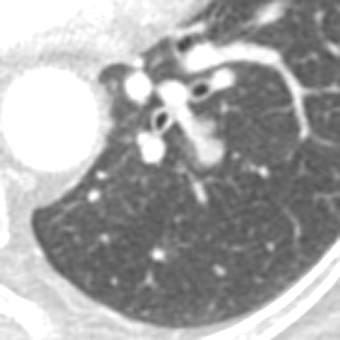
CT of the chest, series of six magnified axial images, cranial to caudal, lung window.
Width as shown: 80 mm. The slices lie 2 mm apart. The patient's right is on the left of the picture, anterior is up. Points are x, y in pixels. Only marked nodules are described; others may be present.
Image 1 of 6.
A solid nodule is seen in the lung; it measures about 0.7 x 0.6 cm on this slice. This slice passes near its upper edge. Location on the image: (212, 152).
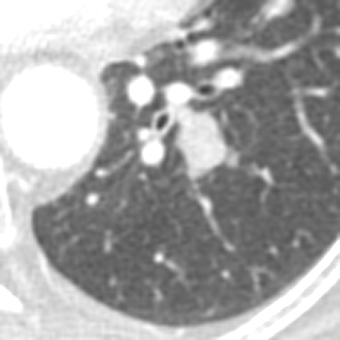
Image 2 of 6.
This slice shows a solid nodule of about 1.4 x 1.1 cm in the lung.
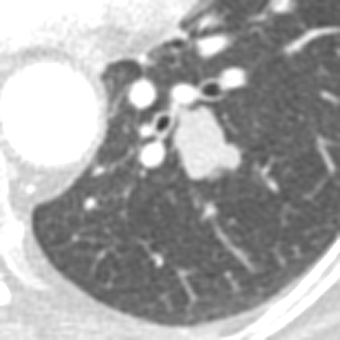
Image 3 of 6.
A solid nodule is seen in the lung, away from the chest wall; it measures about 1.8 x 1.5 cm on this slice. It is dense throughout, with no ground-glass part.
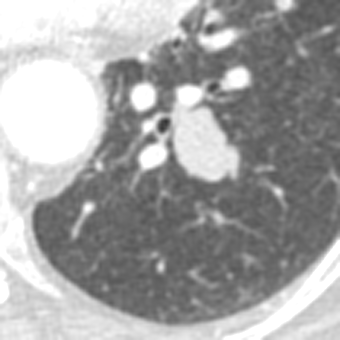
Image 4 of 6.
This slice shows a solid nodule of about 1.8 x 1.3 cm in the lung, away from the chest wall.
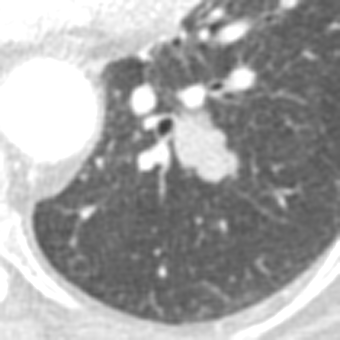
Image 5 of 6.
A solid nodule is seen in the lung, away from the chest wall; it measures about 1.8 x 1.1 cm on this slice.
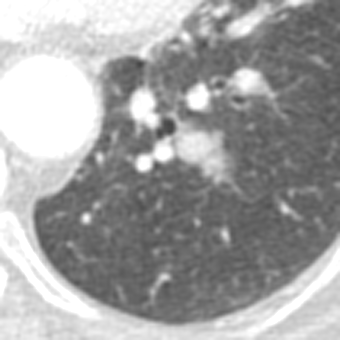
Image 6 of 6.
Solid nodule in the lung, about 0.9 x 0.7 cm. It is larger on the slices above. Location on the image: (193, 147).
Impression: Solid nodule in the lung. It has a volume of about 1.5 mL and a craniocaudal extent of 16 mm.